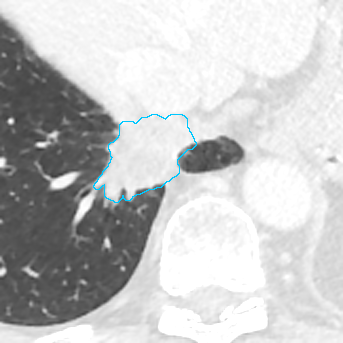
Chest CT, magnified axial slice, lung window (level -600, width 1500 HU).
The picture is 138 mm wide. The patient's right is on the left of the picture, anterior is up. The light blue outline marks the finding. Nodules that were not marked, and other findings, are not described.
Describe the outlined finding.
A solid mass is seen in the lung; it measures about 45 x 29 mm on this slice.
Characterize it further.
It is of uniform soft-tissue density and hides the vessels within it.